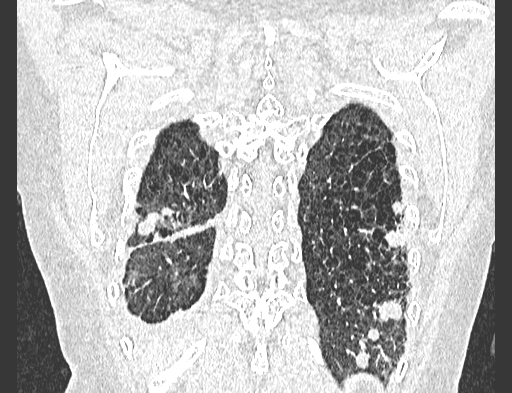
CT of the lungs, contrast-enhanced, coronal reconstruction, lung window settings.
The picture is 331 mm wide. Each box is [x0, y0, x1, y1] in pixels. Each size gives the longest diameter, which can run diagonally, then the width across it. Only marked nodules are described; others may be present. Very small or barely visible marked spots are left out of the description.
- Findings: This plane shows at least four nodules. (1) Pulmonary nodule, 11 x 10 mm, in the basal zone of the left lung, within [356, 354, 371, 367]. (2) 9 mm pulmonary nodule in the basal zone of the left lung, within [368, 328, 379, 339]. (3) 17 x 13 mm solid pulmonary nodule in the left basal lung, within [379, 302, 403, 319]. (4) 14 x 11 mm pulmonary nodule in the left lung, within [386, 231, 405, 245].
- Impression: Multiple pulmonary nodules in the left lung, up to 17 mm here.